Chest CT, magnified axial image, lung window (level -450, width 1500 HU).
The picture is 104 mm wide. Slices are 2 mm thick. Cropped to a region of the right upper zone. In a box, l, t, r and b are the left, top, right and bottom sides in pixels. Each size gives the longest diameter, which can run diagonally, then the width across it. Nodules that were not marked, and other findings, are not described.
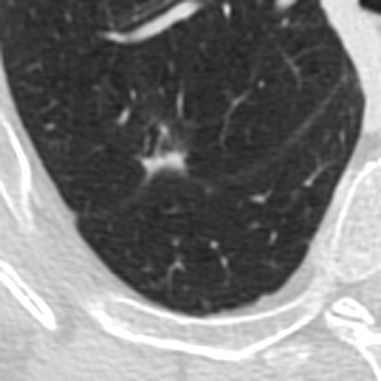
On this image: This slice shows a solid nodule of about 1.3 x 0.7 cm in the upper zone of the right lung. It lies within l=141, t=148, r=185, b=179.